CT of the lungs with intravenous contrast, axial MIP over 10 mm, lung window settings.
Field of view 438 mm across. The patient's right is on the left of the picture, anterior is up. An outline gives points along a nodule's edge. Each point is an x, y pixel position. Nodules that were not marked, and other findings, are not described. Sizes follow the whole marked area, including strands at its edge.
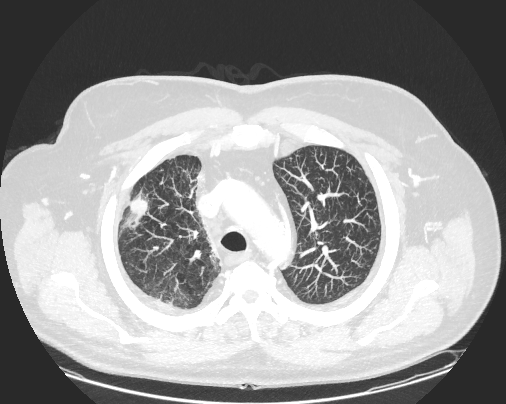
Findings: There is an irregular solid lung nodule in the right upper lobe, measuring about 3.2 x 1.8 cm. Its edge follows 141,192 136,199 129,202 128,205 131,208 131,213 126,220 125,225 128,223 131,226 136,225 137,220 141,218 147,211 147,202 140,197.
Impression: 3.2 cm solid lung nodule in the right upper lobe.